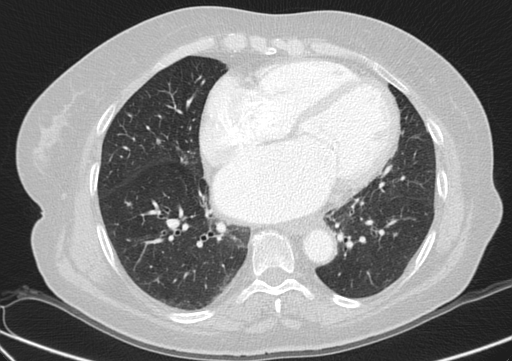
CT of the lungs, contrast-enhanced, axial slice at the level of the lower lung zones, lung window.
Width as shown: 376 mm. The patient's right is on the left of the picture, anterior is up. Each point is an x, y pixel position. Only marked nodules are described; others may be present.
- Findings: This slice shows a nodule of about 5 mm in the left lower zone, away from the chest wall.
- Position: (395, 234).
- Impression: Nodule in the lower zone of the left lung, mean diameter 4 mm.